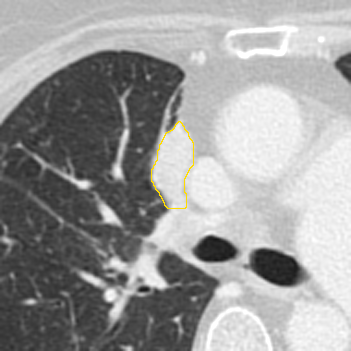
Chest CT, targeted axial slice, lung window settings.
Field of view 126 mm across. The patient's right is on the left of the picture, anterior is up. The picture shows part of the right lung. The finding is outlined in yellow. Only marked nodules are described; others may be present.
- Findings: A solid mass is seen in the right lung; it measures about 30 by 13 mm on this slice.